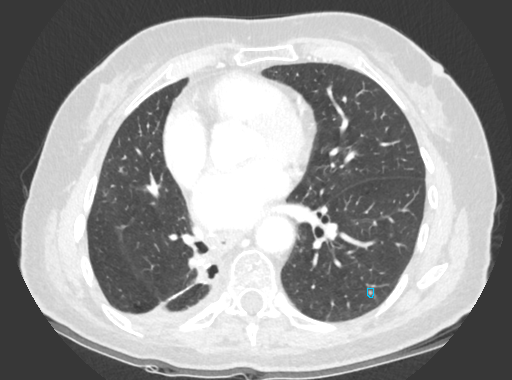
CT of the chest with intravenous contrast, axial image, lung window (level -600, width 1500 HU).
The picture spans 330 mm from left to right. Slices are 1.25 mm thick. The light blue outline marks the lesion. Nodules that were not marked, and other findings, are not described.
Description: Nodule in the left lung, posteriorly, subpleural, about 5 mm.
Summary: Nodule in the left lung, 5 mm.